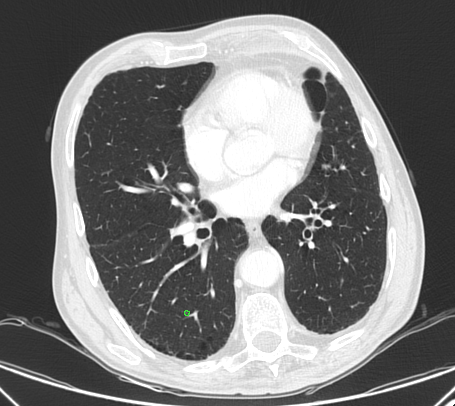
Chest CT, axial image, lung window settings.
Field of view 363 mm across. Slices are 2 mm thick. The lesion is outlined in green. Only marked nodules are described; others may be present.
A nodule is seen in the right lung, posterior; it measures about 0.3 x 0.3 cm on this slice.